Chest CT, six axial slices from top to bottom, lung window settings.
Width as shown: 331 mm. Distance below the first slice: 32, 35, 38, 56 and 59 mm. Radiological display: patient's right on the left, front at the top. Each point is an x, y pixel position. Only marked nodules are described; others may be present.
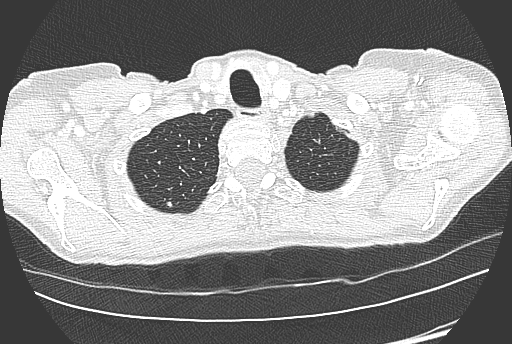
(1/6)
There is a nodule in the right upper lobe, posterior, measuring about 4 mm. It lies at (169, 204).
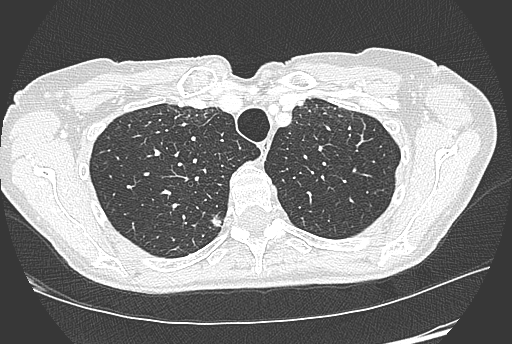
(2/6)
There is a solid nodule in the right upper zone, posteriorly, measuring about 8 x 6 mm. Location on the image: (217, 223).
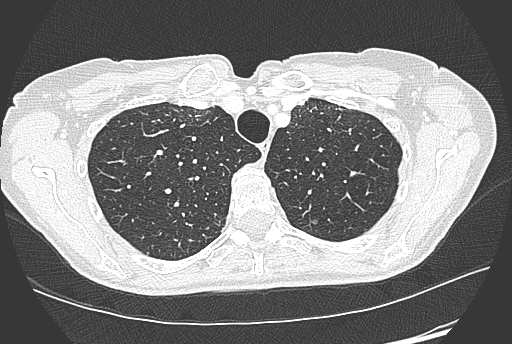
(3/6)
A nodule is seen in the left upper zone, posteriorly, close to the pleura; it measures about 5 mm on this slice. It lies about 8 mm from the chest wall pleura. Position: (315, 222).
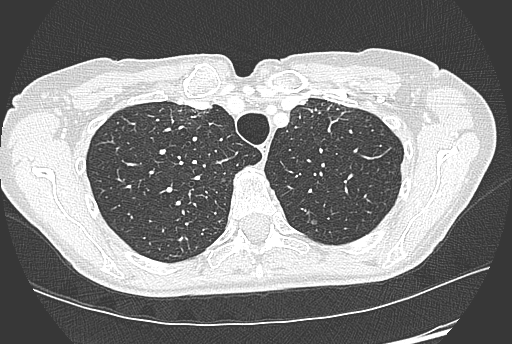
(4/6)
Nodule in the left upper zone, posteriorly, about 4 mm. It lies at (314, 222).
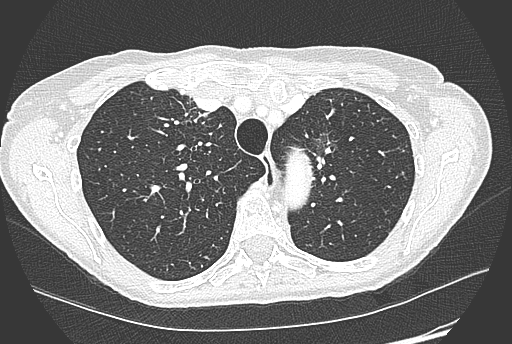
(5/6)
A lesion is seen in the right upper lobe, anterior; it measures about 3 mm on this slice. Location on the image: (205, 114).
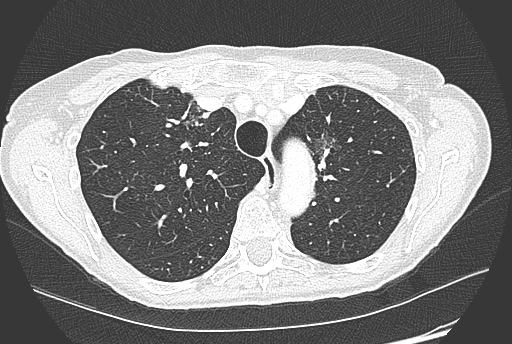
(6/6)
There is a lesion in the right upper lobe, anterior, abutting the mediastinal or hilar structures, measuring about 6 x 4 mm. Position: (206, 115).
Impression: These slices show multiple nodules in both lungs.